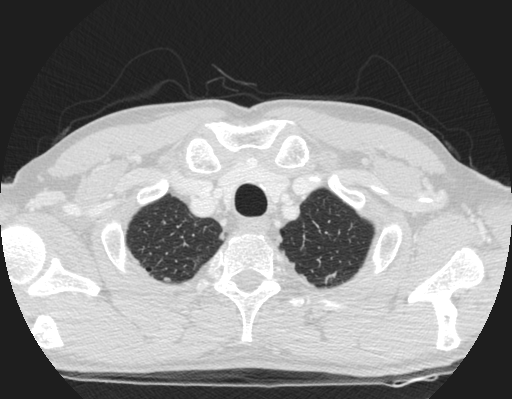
CT of the chest, contrast-enhanced, five axial slices from top to bottom, lung window.
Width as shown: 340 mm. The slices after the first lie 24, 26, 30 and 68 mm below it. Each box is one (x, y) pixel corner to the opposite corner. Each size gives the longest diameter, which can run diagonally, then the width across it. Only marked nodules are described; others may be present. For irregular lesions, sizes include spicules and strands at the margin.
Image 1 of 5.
No nodule is marked on this slice.
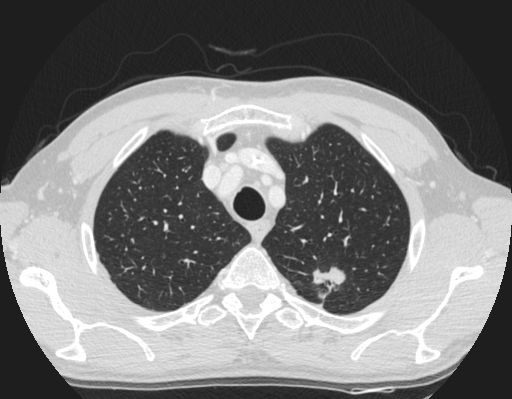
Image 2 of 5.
Solid nodule in the upper zone of the left lung, posterior, about 22 by 12 mm. Position: (313, 266) to (344, 284).
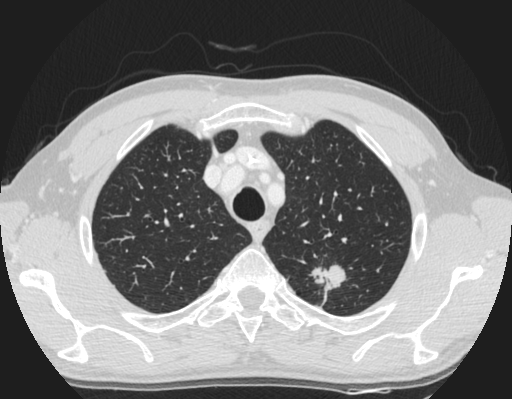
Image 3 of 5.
It measures about 23 by 14 mm on this slice. It lies within (311, 266) to (345, 286).
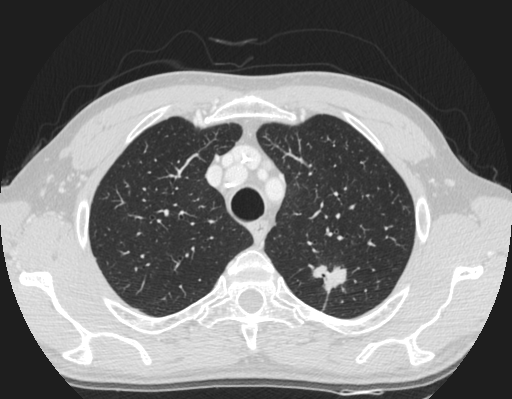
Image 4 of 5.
The nodule measures about 22 by 17 mm here. Position: (313, 265) to (345, 290).
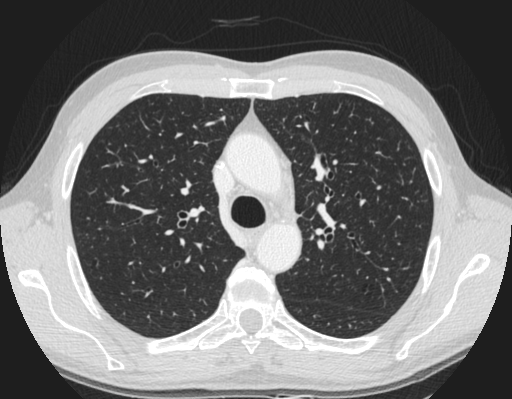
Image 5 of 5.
No nodule is recorded at this level.
IMPRESSION: Solid nodule in the left upper lung. It has a volume of about 2.7 mL and a craniocaudal extent of 17 mm.